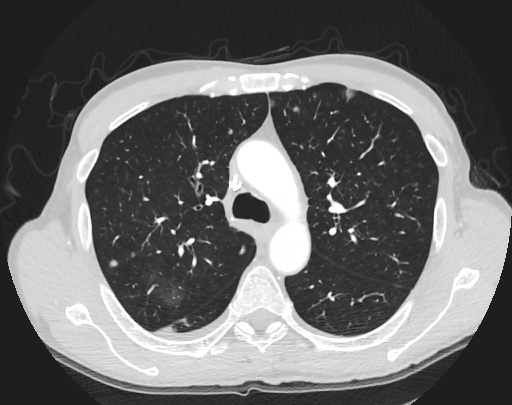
CT of the chest, contrast-enhanced, axial slice, lung window.
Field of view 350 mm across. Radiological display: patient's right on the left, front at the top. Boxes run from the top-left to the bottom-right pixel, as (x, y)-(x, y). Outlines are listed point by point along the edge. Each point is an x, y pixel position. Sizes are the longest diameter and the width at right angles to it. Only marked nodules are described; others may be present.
This slice shows seven pulmonary nodules. (1) 0.6 x 0.6 cm pulmonary nodule in the right upper zone, posterior, subpleural, within (110, 259)-(118, 266). (2) 0.4 x 0.3 cm pulmonary nodule in the upper zone of the right lung, away from the chest wall, at (133, 255). (3) Solid pulmonary nodule, 1.6 x 0.6 cm, in the right lung, posteriorly, outline (176, 328) (172, 324) (154, 331) (175, 332). (4) 0.5 x 0.4 cm pulmonary nodule in the right upper lung, anterior, at (230, 133). (5) Pulmonary nodule, 0.8 x 0.4 cm, in the right upper lung, within (239, 245)-(245, 255). (6) 0.5 x 0.4 cm pulmonary nodule in the left upper zone, anteriorly, subpleural, within (293, 107)-(300, 112). (7) Pulmonary nodule, 0.9 x 0.7 cm, in the left upper lung, anteriorly, within (346, 88)-(355, 101).